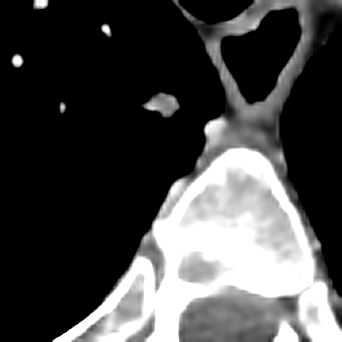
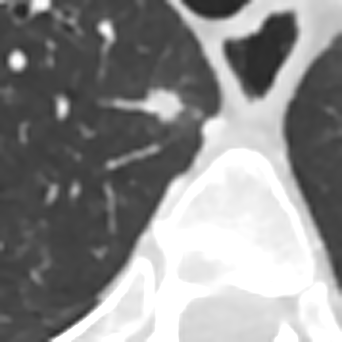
CT of the lungs, transverse slice, magnified, shown in a soft-tissue window and a lung window.
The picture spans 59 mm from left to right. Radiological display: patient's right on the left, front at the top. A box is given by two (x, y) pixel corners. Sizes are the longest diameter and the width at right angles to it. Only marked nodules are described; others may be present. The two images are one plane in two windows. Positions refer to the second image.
This slice shows a solid nodule of about 0.7 x 0.6 cm in the lung. It lies within (144, 88)-(183, 126).